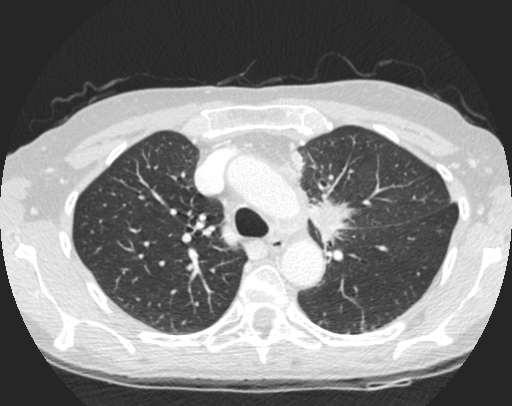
Thoracic CT, five axial slices from top to bottom, lung window.
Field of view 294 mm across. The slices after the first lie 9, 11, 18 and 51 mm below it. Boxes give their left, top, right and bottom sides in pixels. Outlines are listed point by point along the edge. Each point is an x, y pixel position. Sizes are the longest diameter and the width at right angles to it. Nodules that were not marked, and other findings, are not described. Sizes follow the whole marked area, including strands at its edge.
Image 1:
This slice shows a solid mass of about 25 x 23 mm in the left upper lobe. It is larger on the slices below. Its outline runs through (307, 207) (309, 216) (325, 241) (333, 236) (337, 228) (343, 227) (341, 220) (349, 212) (345, 206) (331, 206) (326, 202) (320, 203) (320, 207) (313, 205) (311, 209).
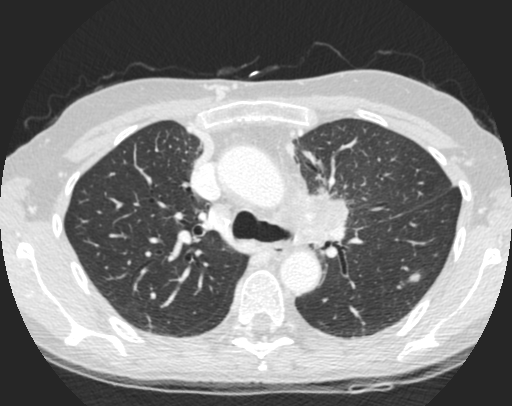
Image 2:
There are two pulmonary lesions on this slice. (1) 44 x 41 mm solid mass in the left upper lobe, abutting the mediastinal or hilar structures, outline (300, 177) (290, 199) (271, 220) (293, 231) (294, 244) (304, 245) (316, 242) (321, 246) (331, 239) (333, 233) (342, 226) (347, 210) (343, 202) (329, 201) (328, 194) (310, 197). (2) Pulmonary nodule, 4 mm, in the left lung, posteriorly, within left=412, top=275, right=418, bottom=279.
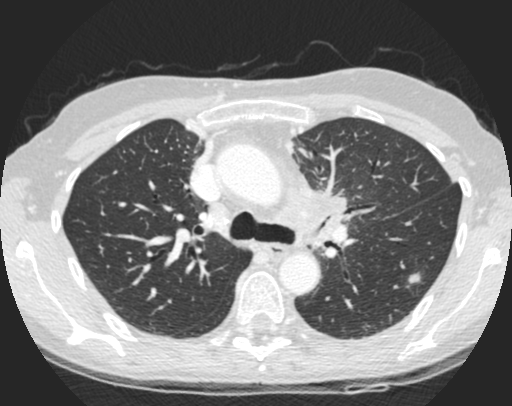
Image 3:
This slice shows two pulmonary lesions. (1) Solid mass, 39 x 35 mm, in the left upper lobe, abutting the mediastinal or hilar structures, outline (343, 198) (328, 198) (314, 193) (308, 184) (305, 184) (300, 191) (291, 194) (282, 223) (296, 232) (297, 243) (300, 245) (330, 239) (340, 223) (341, 213) (345, 208). (2) Pulmonary nodule, 5 mm, in the left lung, posteriorly, close to the pleura, within left=411, top=275, right=418, bottom=281.
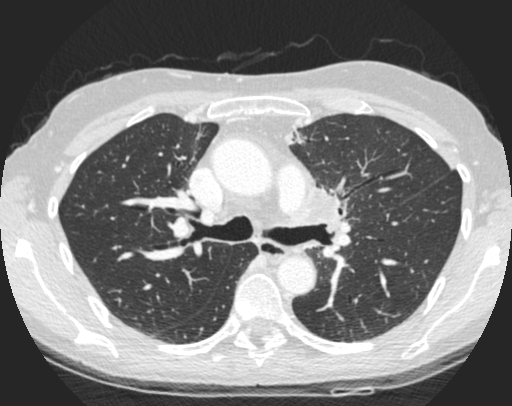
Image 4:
This slice shows a solid mass of about 33 x 26 mm in the left upper lobe. It is larger on the slices above. Outline: (313, 188) (307, 196) (300, 224) (326, 223) (328, 232) (335, 230) (336, 236) (343, 236) (344, 233) (340, 230) (336, 211) (338, 201) (328, 197) (323, 191).
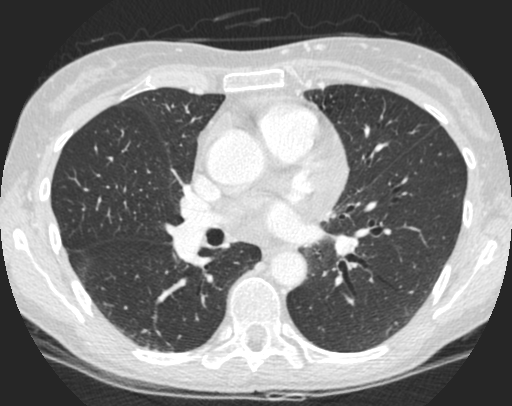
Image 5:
No nodule is marked on this slice.
Conclusion: Two lesions are seen on these slices in the left lung.